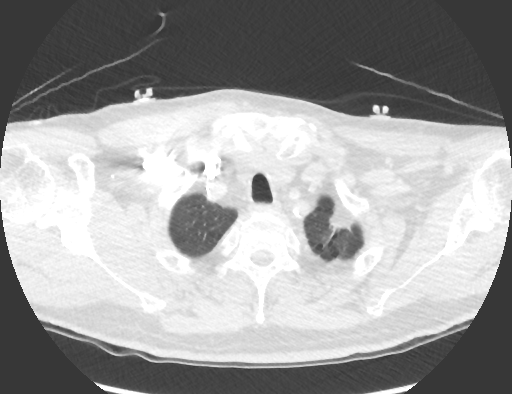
CT of the lungs, four axial slices from top to bottom, lung window settings.
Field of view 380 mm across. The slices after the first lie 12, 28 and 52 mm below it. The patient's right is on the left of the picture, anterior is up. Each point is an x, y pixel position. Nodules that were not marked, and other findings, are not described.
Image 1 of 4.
Solid mass in the left apical zone, about 2.2 x 1.8 cm. Position: (340, 220).
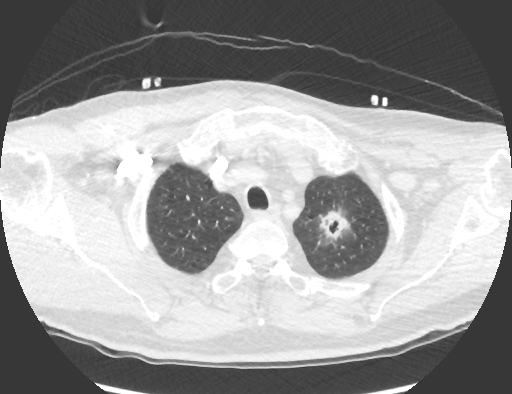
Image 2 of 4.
It measures about 2.4 x 2.3 cm on this slice. It lies at (334, 223).
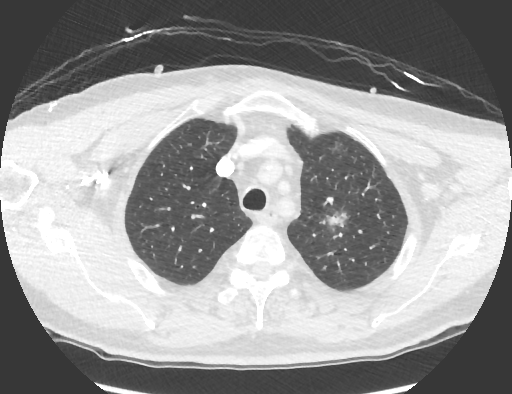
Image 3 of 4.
The mass measures about 1.7 x 1.2 cm here. It is larger on the slices above. Position: (339, 219).
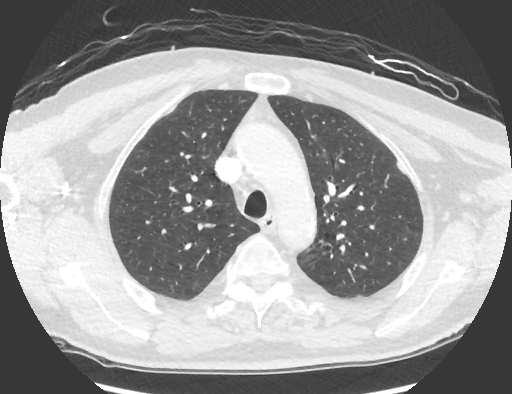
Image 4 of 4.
No nodule is marked on this slice.
Summary: Solid mass in the left apical lung, up to 2.4 cm on these images.